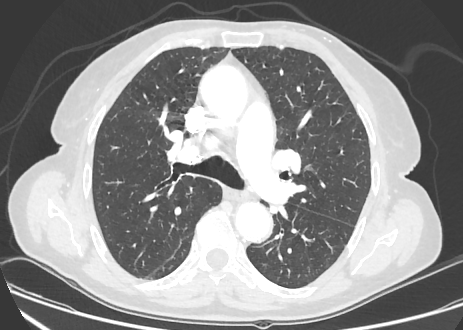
CT of the chest, contrast-enhanced, series of four axial images, cranial to caudal, lung window settings.
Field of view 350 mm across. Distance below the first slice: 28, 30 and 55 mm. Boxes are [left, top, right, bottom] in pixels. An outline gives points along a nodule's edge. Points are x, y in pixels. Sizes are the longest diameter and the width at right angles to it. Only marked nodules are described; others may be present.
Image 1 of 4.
No nodule is marked on this slice.
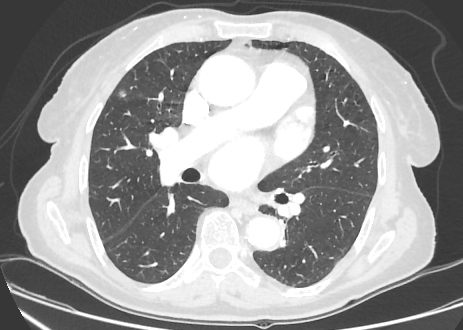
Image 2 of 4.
There is a solid nodule in the right mid lung, anterior, measuring about 6 by 4 mm. It lies within [120, 91, 126, 96].
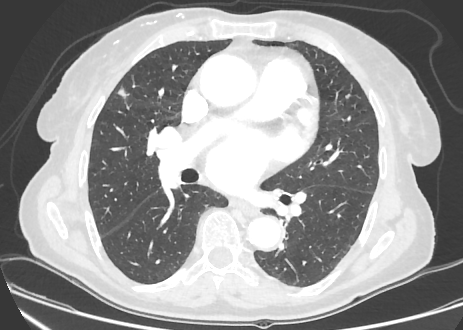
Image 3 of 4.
At this level it is about 11 by 9 mm. This is its widest level. Its edge follows 122,85 121,89 118,91 118,94 123,96 125,99 130,94 129,93 126,94 123,91.
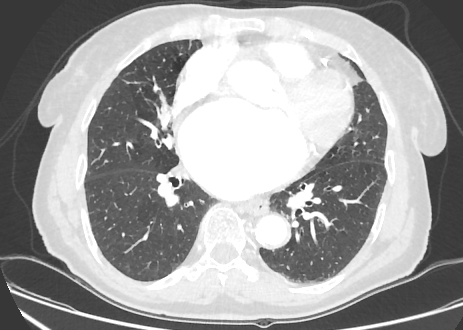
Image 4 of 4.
No nodule is marked on this slice.
Summary: Solid nodule in the right mid zone, up to 11 mm on these images.